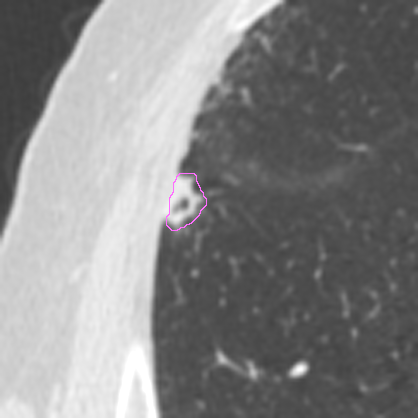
Chest CT, targeted axial image, lung window.
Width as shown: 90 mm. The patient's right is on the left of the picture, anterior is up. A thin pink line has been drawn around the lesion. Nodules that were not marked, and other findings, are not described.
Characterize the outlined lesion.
Lesion in the lung, about 1.2 x 0.8 cm.